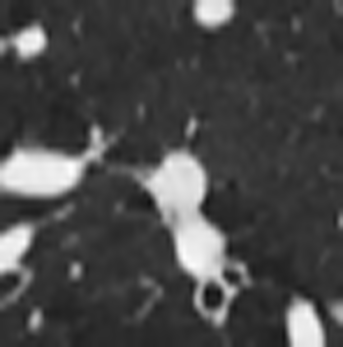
CT of the chest, sagittal reconstruction, magnified, lung window.
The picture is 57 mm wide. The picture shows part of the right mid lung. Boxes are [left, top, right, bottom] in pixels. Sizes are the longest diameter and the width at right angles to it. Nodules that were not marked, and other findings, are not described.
Description: Solid lesion in the right mid zone, about 10 by 9 mm. It is of uniform soft-tissue density and hides the vessels within it. Position: [151, 151, 205, 203].
Summary: 10 mm solid lesion in the right mid zone.